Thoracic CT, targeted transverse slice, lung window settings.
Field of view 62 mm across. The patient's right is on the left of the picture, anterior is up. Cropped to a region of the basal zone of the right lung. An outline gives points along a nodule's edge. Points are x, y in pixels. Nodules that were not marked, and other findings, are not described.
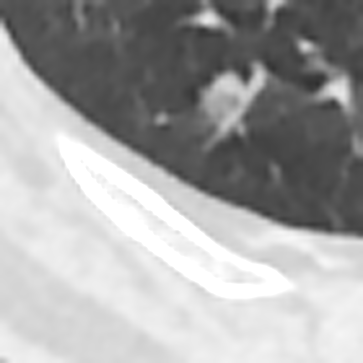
Findings: A pulmonary nodule is seen in the right basal lung; it measures about 7 mm on this slice. Outline: 221,83 207,107 215,123 230,123 242,116 246,105 236,89.